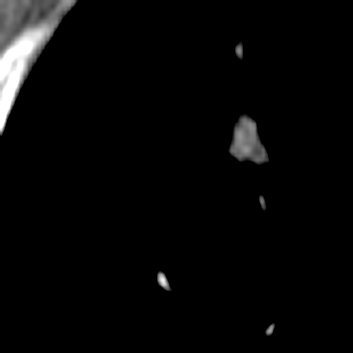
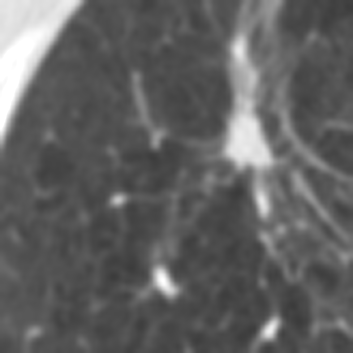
Thoracic CT, targeted transverse slice, mediastinal window, then lung window.
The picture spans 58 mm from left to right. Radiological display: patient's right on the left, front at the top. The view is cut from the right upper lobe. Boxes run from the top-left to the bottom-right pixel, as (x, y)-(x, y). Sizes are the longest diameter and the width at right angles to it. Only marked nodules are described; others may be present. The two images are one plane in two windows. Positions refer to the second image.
This slice shows a solid lung nodule of about 11 x 8 mm in the right upper lobe, away from the chest wall. It is of uniform soft-tissue density and hides the vessels within it. Position: (224, 108)-(275, 171).